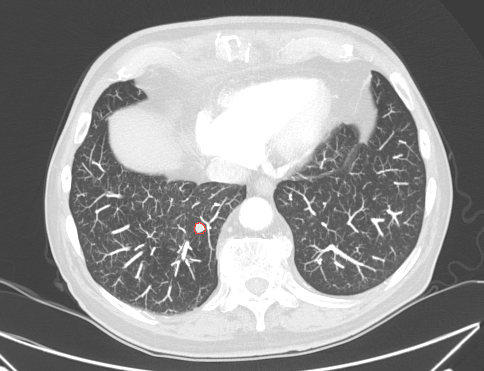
Thoracic CT, axial MIP over 9 mm, lung window (level -600, width 1600 HU).
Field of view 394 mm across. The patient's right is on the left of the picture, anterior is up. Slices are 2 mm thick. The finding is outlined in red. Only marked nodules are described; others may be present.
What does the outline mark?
This projection shows a rounded solid nodule of about 8 mm in the basal zone of the right lung.